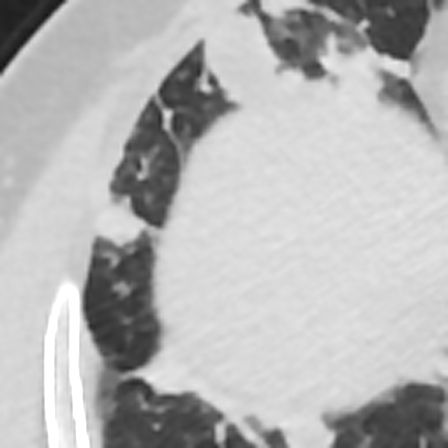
CT of the lungs, series of three enlarged axial images, cranial to caudal, lung window (level -450, width 1500 HU).
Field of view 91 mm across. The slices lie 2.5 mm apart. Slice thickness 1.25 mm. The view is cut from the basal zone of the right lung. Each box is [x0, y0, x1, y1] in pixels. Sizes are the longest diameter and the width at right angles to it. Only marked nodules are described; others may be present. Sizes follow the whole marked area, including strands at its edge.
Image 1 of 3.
At least two lesions are seen on this slice. (1) Solid lesion, 11 by 8 mm, in the right basal lung, within [95, 203, 147, 242]. (2) Irregular mass or group of merging nodules, 38 by 20 mm, in the right lung, within [205, 11, 382, 105].
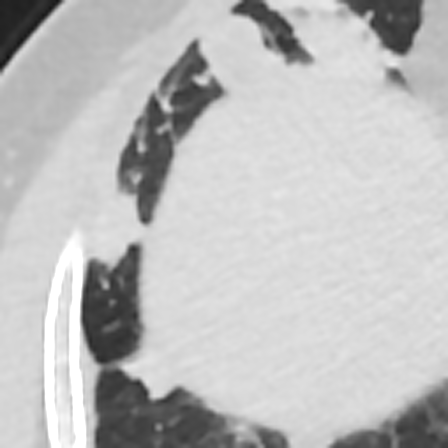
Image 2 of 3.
There are two pulmonary nodules on this slice. (1) Solid lesion, 16 by 9 mm, in the right basal lung, within [99, 181, 147, 260]. (2) 20 by 15 mm lesion in the right lung, within [201, 14, 288, 93].
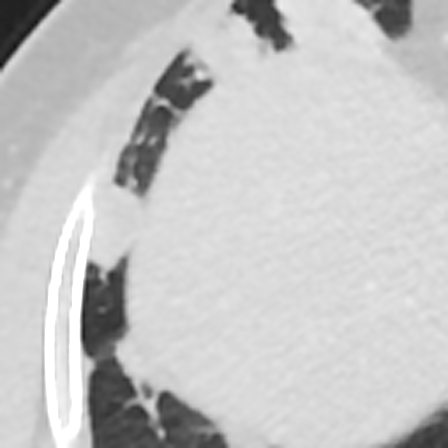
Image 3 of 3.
Two nodules are seen on this slice. (1) 18 by 11 mm solid lesion in the basal zone of the right lung, within [92, 187, 149, 271]. (2) 15 by 15 mm lesion in the right lung, within [191, 7, 262, 79].
Summary: These slices show multiple lesions in the right lung.